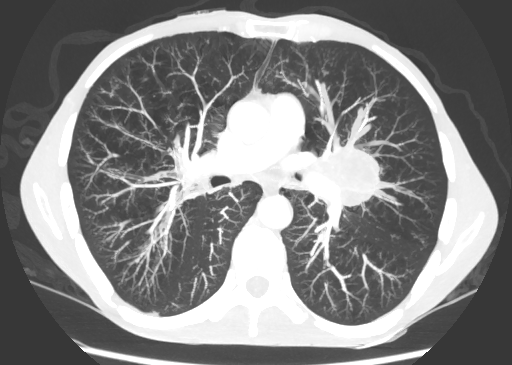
CT of the chest, axial maximum intensity projection, 11 mm slab, lung window (level -600, width 1500 HU).
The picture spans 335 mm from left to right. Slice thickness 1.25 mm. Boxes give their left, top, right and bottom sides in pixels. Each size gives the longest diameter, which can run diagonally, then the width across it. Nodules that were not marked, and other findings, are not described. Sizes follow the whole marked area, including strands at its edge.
FINDINGS: There is a solid mass in the left mid lung, measuring about 58 by 56 mm. Location on the image: left=302, top=135, right=390, bottom=220.
Impression: Solid mass in the left mid zone, 58 mm.